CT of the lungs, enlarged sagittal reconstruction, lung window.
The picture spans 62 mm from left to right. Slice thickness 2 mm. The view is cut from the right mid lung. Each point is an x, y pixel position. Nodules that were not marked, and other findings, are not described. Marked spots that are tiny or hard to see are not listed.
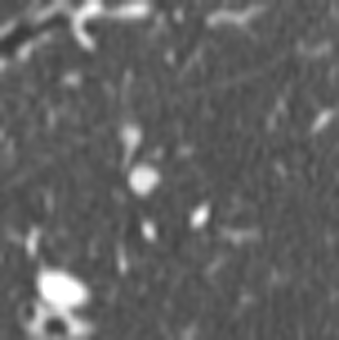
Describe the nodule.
This plane shows a nodule of about 4 mm in the mid zone of the right lung.
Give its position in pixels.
Location on the image: (145, 179).